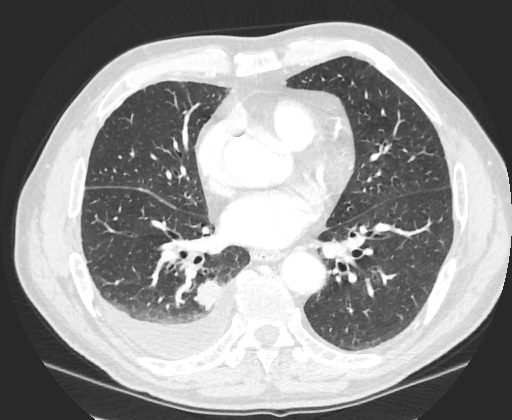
Thoracic CT, contrast-enhanced, transverse slice at the level of the lower lung zones, lung window.
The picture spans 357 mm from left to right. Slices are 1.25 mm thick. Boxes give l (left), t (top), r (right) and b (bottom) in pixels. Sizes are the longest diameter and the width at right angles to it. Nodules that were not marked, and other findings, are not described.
Solid nodule in the right lower lobe, posterior, about 22 x 14 mm. Position: l=197, t=280, r=220, b=309.